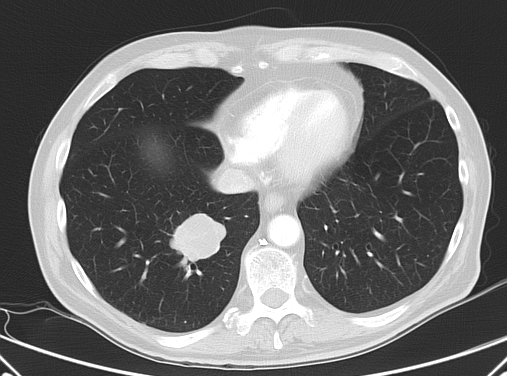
Chest CT, contrast-enhanced, whole-chest slice followed by magnified views.
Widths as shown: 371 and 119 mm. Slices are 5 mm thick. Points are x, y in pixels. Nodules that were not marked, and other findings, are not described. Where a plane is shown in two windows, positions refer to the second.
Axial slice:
A solid lung mass is seen in the right lower lobe, away from the chest wall; it measures about 43 x 34 mm on this slice. Location on the image: (199, 238).
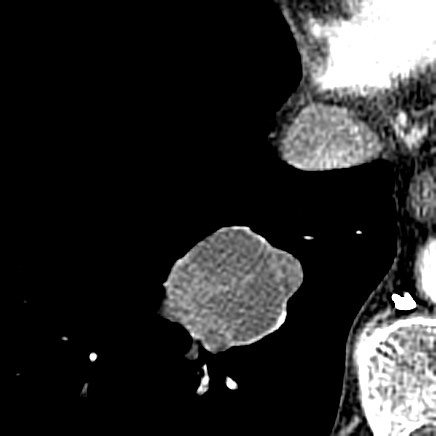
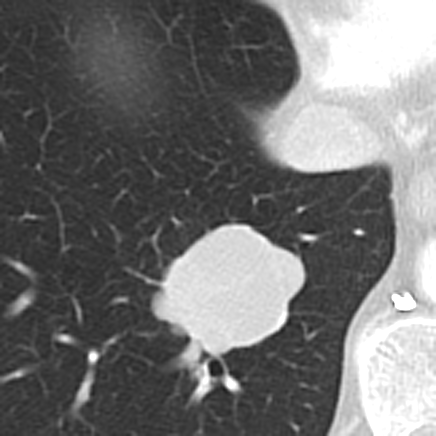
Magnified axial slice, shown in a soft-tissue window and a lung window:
Solid lung mass in the right lower lobe, surrounded by aerated lung, about 43 x 34 mm. On the soft-tissue window it remains visible, about 30 HU.
Summary: Solid lung mass in the right lower lobe, up to 43 mm on these images.